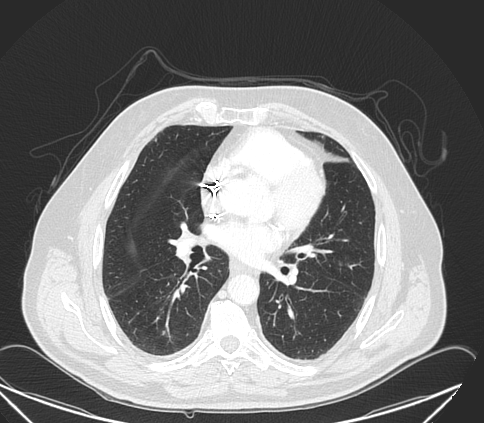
CT of the lungs with intravenous contrast, axial slice, lung window.
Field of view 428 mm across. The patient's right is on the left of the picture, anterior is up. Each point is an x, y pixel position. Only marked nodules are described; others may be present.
- Findings: There is a nodule in the mid zone of the right lung, posterior, measuring about 5 mm.
- Position: (164, 333).